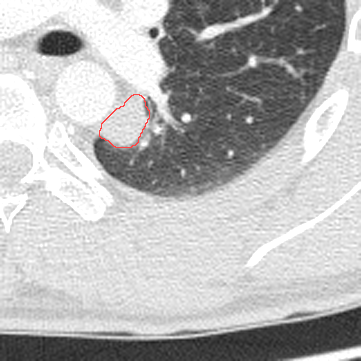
CT of the lungs, targeted axial slice, lung window settings.
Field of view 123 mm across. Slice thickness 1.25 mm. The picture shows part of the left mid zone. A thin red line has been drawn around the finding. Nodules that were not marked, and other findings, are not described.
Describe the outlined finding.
Solid nodule in the mid zone of the left lung, about 19 x 12 mm.